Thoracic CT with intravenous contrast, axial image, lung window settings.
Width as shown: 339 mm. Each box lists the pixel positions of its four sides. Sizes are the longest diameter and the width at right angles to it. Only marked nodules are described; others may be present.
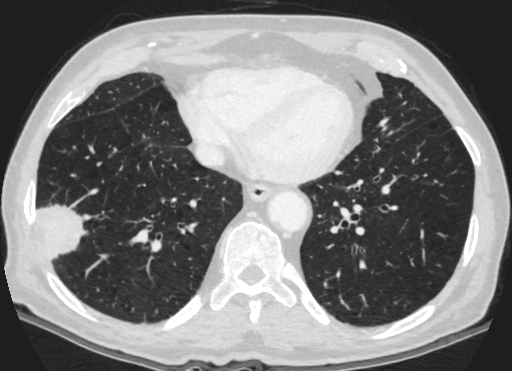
FINDINGS: This slice shows a solid mass of about 36 x 33 mm in the right lower lobe, abutting the pleura. Position: left=36, top=207, right=82, bottom=259.
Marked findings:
Solid mass in the right lower lobe, 36 mm.